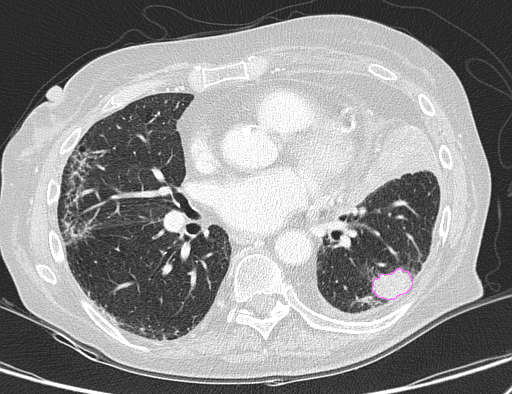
Thoracic CT, contrast-enhanced, axial image, lung window.
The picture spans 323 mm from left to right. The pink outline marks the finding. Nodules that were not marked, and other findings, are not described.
FINDINGS: There is a solid nodule in the left lung, posterior, against the costal pleura, measuring about 2.5 x 1.7 cm. It is dense throughout, with no ground-glass part.